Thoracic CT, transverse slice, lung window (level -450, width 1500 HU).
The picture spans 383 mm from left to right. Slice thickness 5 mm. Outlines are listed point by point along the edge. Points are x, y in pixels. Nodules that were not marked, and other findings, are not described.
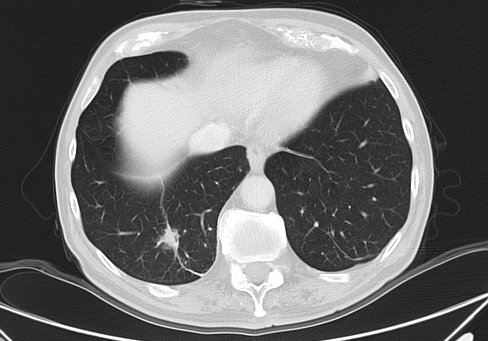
FINDINGS: Rounded lung nodule in the basal zone of the right lung, posterior, away from the chest wall, about 16 x 15 mm. Its edge follows (167, 229) (162, 236) (161, 241) (169, 248) (174, 248) (177, 244) (177, 230).